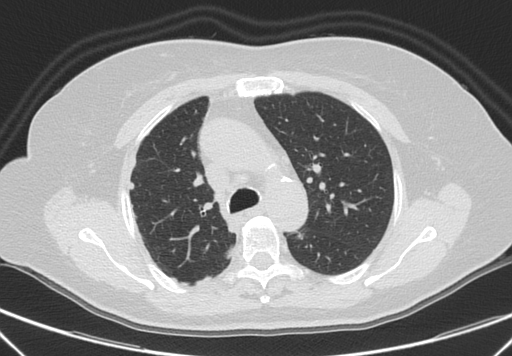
Chest CT, axial slice, lung window (level -500, width 1500 HU).
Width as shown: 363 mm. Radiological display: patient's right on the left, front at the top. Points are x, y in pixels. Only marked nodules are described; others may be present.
A solid nodule is seen in the left upper zone, posterior; it measures about 0.5 x 0.5 cm on this slice. It is larger on the slices above. It lies at (300, 236).